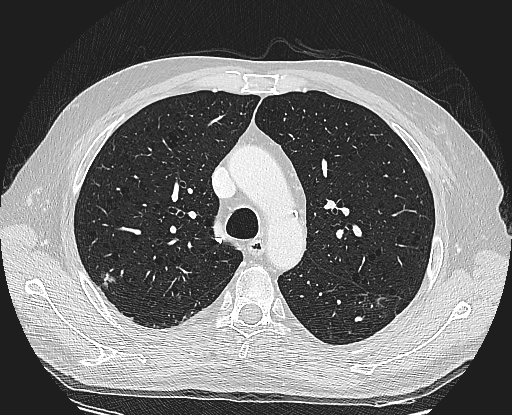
Thoracic CT with intravenous contrast, transverse slice, lung window (level -450, width 1500 HU).
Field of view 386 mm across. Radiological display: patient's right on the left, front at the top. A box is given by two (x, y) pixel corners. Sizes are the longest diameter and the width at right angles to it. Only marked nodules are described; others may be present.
On this image: Nodule in the right upper zone, posterior, about 10 by 8 mm. This slice passes near its upper edge. Location on the image: (103, 274)-(113, 287).